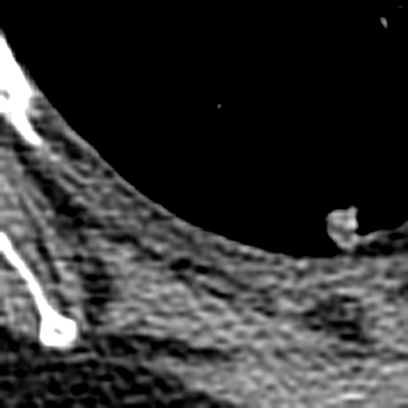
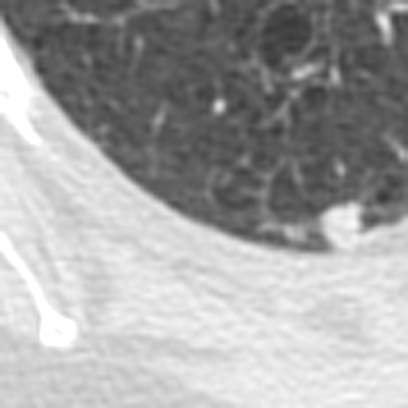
CT of the chest, magnified transverse slice, mediastinal window, then lung window.
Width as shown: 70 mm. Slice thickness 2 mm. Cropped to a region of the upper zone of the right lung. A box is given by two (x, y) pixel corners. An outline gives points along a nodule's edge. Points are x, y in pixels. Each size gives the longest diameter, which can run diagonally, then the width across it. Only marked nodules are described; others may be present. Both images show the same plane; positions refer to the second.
{"findings": "There are two pulmonary nodules on this slice. (1) Lung nodule, 5 mm, in the right upper zone, abutting the pleura, within (284, 225)-(311, 247). (2) Solid lung nodule, 9 x 7 mm, in the right lung, outline (364, 207) (343, 206) (321, 223) (322, 237) (336, 246) (356, 241) (366, 220)."}